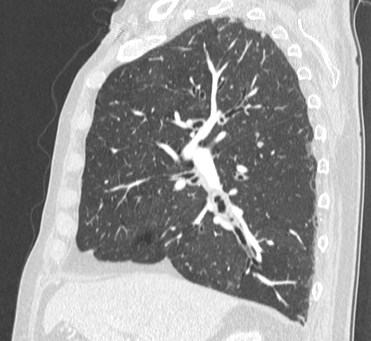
Thoracic CT with intravenous contrast, sagittal reconstruction, lung window settings.
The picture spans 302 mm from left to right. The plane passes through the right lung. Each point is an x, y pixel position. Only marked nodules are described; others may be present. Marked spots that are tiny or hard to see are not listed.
{"findings": "Nodule in the mid zone of the right lung, posteriorly, about 4 mm.", "position": "(260, 143)."}